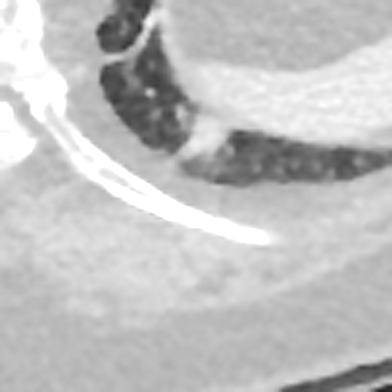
CT of the chest, axial slice, magnified, lung window (level -450, width 1500 HU).
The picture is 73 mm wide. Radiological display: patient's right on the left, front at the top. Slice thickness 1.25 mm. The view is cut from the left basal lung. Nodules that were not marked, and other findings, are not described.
Findings: This slice shows a solid nodule of about 1.1 x 0.7 cm in the left basal lung.